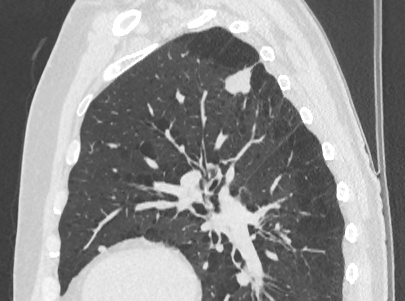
CT of the chest, sagittal reconstruction, lung window settings.
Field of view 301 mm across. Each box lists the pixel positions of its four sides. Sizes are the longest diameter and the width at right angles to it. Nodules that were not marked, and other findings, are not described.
{"findings": "This plane shows a solid mass of about 25 by 19 mm in the lung, posteriorly.", "appearance": "It is of uniform soft-tissue density and hides the vessels within it.", "position": "left=226, top=67, right=251, bottom=93."}